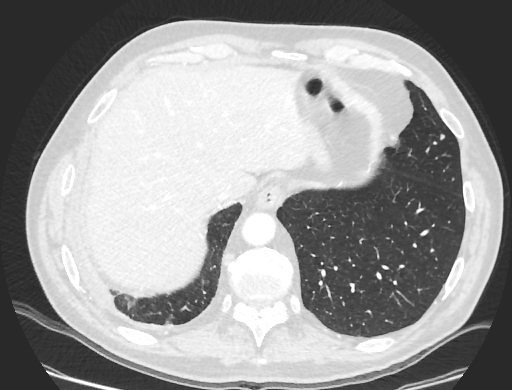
CT of the chest with intravenous contrast, an overview slice, then enlarged views.
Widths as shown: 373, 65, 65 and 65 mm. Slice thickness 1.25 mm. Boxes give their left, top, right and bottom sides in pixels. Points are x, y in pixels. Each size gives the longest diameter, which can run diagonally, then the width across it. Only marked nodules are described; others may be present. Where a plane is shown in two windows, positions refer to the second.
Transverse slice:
A nodule is seen in the left lower lung, anteriorly, close to the pleura; it measures about 0.5 x 0.5 cm on this slice. It lies at (442, 136).
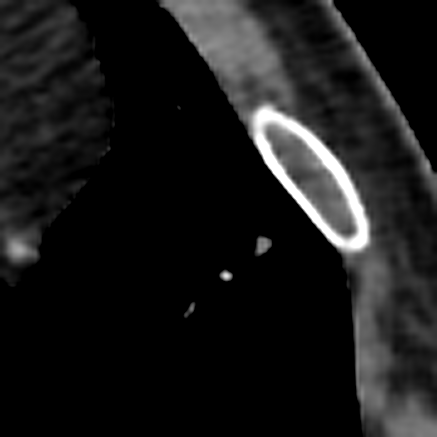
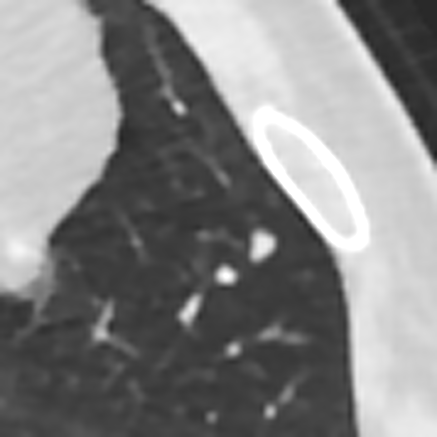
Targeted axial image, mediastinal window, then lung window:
This slice shows a nodule of about 0.5 x 0.5 cm in the lung, subpleural. Position: left=250, top=231, right=279, bottom=264.
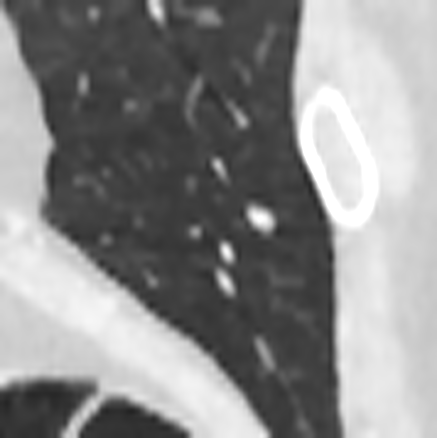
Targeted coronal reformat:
There is a nodule in the lung, measuring about 0.5 x 0.3 cm. Position: left=253, top=204, right=276, bottom=234.
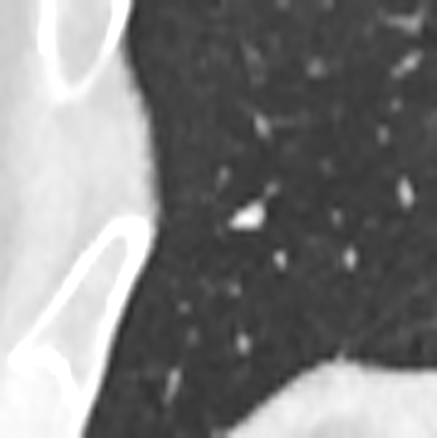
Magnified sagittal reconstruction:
A nodule is seen in the lung; it measures about 0.5 x 0.4 cm on this plane. Its bounding box is left=238, top=202, right=266, bottom=226.
Conclusion: Nodule in the left lower zone. It measures 0.5 x 0.5 cm on its widest slice and 5 mm from top to bottom, volume about 53 mm³.